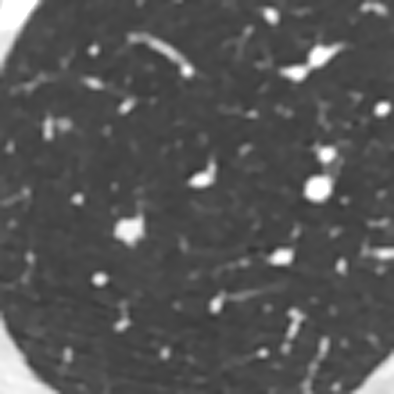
Thoracic CT, magnified transverse slice, lung window.
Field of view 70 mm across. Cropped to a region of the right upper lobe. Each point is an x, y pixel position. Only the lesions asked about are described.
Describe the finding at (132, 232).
Nodule in the right upper lobe, away from the chest wall, about 0.6 x 0.5 cm.
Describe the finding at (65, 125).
Nodule in the right lung, about 0.4 x 0.3 cm.